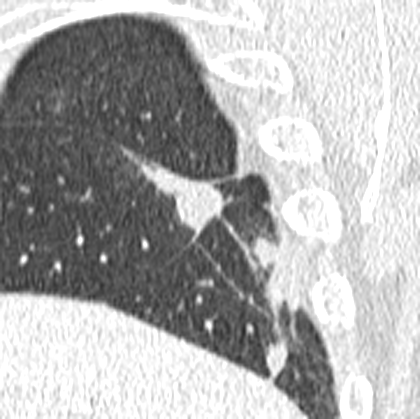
CT of the lungs, magnified sagittal reconstruction, lung window.
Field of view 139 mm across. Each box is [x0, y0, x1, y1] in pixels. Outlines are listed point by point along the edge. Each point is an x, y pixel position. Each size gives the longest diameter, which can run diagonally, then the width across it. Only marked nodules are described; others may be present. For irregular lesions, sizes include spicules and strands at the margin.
Two lesions are seen on this plane. (1) 32 by 17 mm solid nodule, outline 141,164 144,175 161,192 175,198 177,213 183,223 198,234 222,214 225,207 223,191 213,182 192,181 163,166. (2) Solid mass, 46 by 16 mm, within [254, 238, 307, 376].